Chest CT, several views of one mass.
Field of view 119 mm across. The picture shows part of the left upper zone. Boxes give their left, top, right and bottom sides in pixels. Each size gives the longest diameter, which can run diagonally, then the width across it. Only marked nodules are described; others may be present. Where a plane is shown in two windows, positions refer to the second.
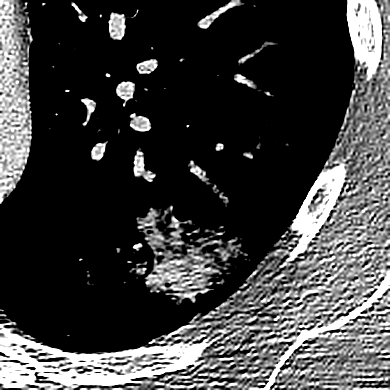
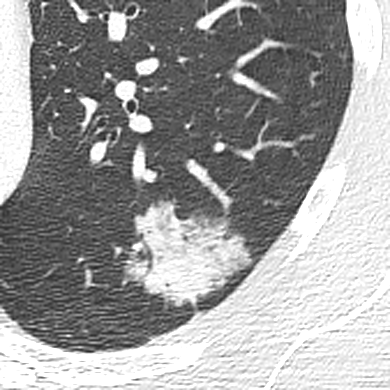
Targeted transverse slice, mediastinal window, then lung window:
This slice shows a mass of about 41 x 36 mm in the left upper zone. Its bounding box is left=120, top=194, right=253, bottom=311.
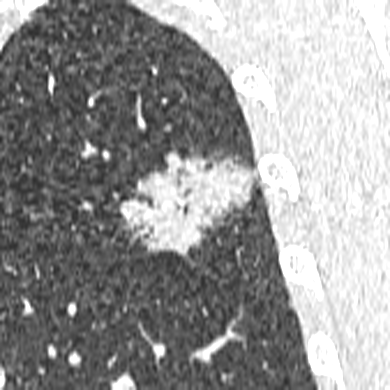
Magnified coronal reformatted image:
At this level it is about 46 x 31 mm. It lies within left=117, top=152, right=259, bottom=257.
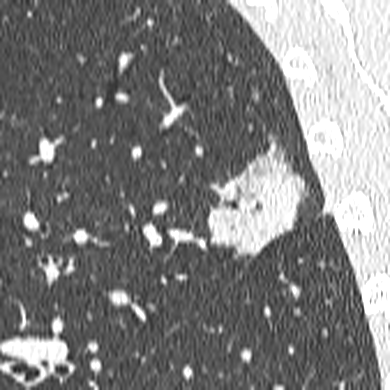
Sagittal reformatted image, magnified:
About 36 x 29 mm here. Position: left=205, top=152, right=308, bottom=262.
Summary: Mass in the upper zone of the left lung. It is 41 x 36 mm at its widest and spans 34 mm craniocaudally.